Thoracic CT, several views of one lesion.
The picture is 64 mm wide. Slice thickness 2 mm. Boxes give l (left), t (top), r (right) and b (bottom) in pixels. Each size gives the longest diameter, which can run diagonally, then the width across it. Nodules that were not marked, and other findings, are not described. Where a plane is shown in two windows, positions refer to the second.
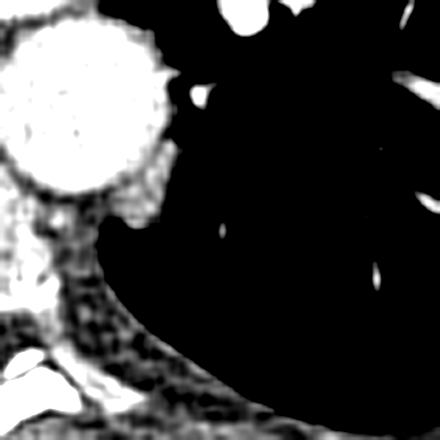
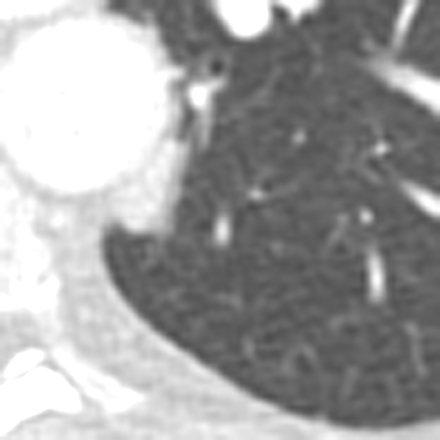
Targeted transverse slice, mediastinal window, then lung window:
Solid lesion in the lung, abutting the mediastinal or hilar structures, about 15 x 8 mm. Its bounding box is l=118, t=147, r=185, b=236.
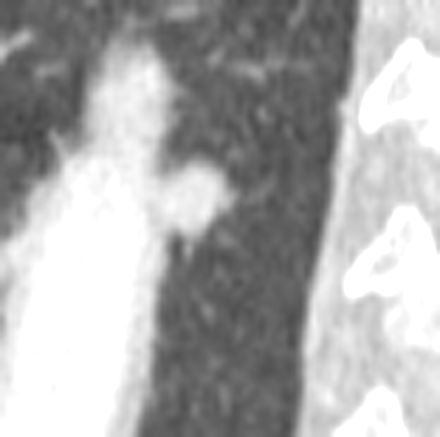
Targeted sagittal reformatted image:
Solid lesion in the lung, about 11 x 10 mm. Location on the image: l=169, t=164, r=237, b=238.
IMPRESSION: Solid lesion in the lung, up to 15 mm on these images.